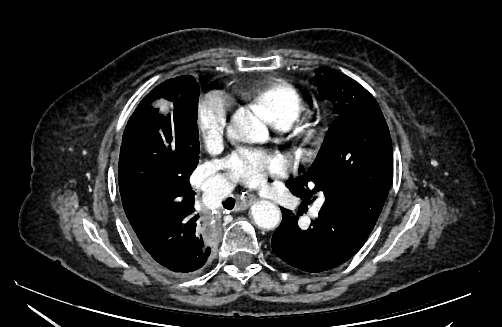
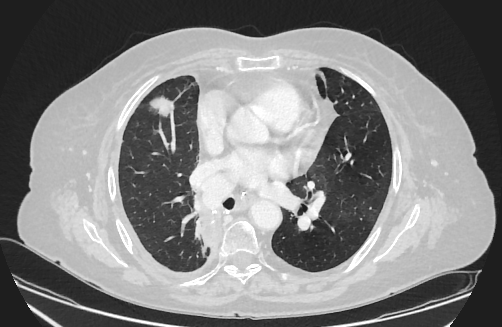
CT of the lungs, contrast-enhanced, transverse slice at the level of the middle lung zones, mediastinal window, then lung window.
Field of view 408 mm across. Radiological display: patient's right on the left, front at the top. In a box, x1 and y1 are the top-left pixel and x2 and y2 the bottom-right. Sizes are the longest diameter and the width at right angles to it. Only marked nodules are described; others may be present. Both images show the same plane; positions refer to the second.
- Findings: This slice shows a solid nodule of about 19 x 14 mm in the mid zone of the right lung, anteriorly, close to the pleura.
- Appearance: It is dense throughout, with no ground-glass part. It is of soft-tissue attenuation, about 30 HU.
- Position: x1=150 y1=98 x2=172 y2=115.
- Impression: Solid nodule in the right mid zone, 19 mm.